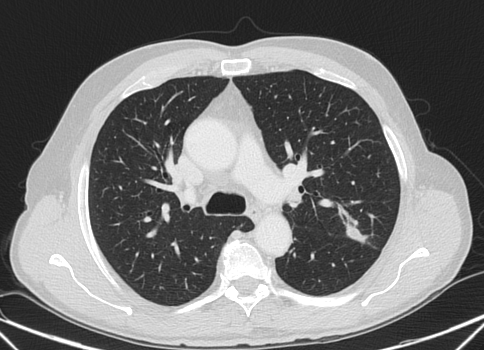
Thoracic CT with intravenous contrast, axial slice, lung window.
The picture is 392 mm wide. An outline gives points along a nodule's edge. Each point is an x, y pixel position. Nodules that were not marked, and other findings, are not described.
- Findings: There is a solid nodule in the left lung, posteriorly, measuring about 2.4 x 1.3 cm.
- Appearance: It is dense throughout, with no ground-glass part.
- Position: 344,223 346,229 346,235 348,237 364,244 369,235 362,235 359,230 354,228 350,224.
- Impression: Left lung: solid nodule, 2.4 cm.